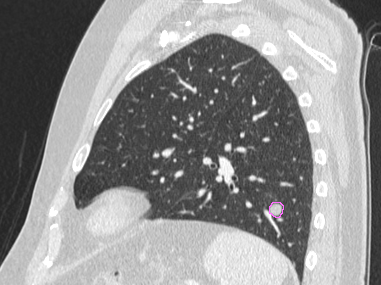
Chest CT with intravenous contrast, sagittal reformat, lung window settings.
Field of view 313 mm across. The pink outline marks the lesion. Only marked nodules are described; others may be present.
Description: A solid nodule is seen in the lower lobe, posterior; it measures about 1.2 x 1.1 cm on this plane. It is of uniform soft-tissue density and hides the vessels within it.
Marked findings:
Solid nodule in the lower lobe, 1.2 cm.